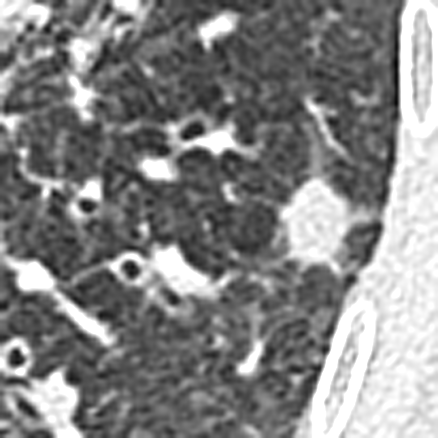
Thoracic CT, series of three enlarged axial images, cranial to caudal, lung window settings.
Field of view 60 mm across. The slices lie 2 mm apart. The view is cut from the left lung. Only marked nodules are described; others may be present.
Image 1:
A solid lung nodule is seen in the left lung, close to the pleura; it measures about 1.2 x 1.0 cm on this slice.
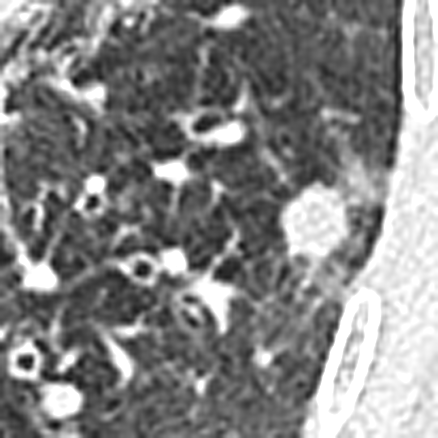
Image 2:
The lung nodule measures about 1.1 x 0.9 cm here. It is dense throughout, with no ground-glass part.
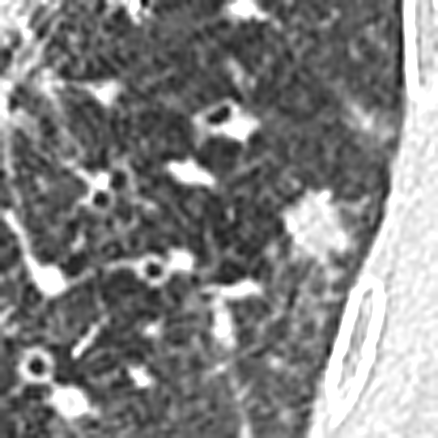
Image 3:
The lung nodule measures about 1.0 x 0.8 cm here.
Summary: Solid lung nodule in the left lung, up to 1.2 cm on these images.